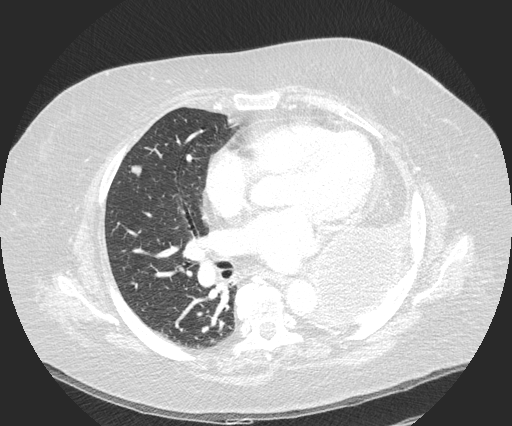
CT of the lungs, axial image, lung window (level -550, width 1400 HU).
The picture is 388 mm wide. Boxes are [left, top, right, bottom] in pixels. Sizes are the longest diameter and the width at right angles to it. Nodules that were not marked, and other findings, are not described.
- Findings: Solid nodule in the right lung, anteriorly, close to the pleura, about 11 x 8 mm.
- Position: [131, 165, 142, 176].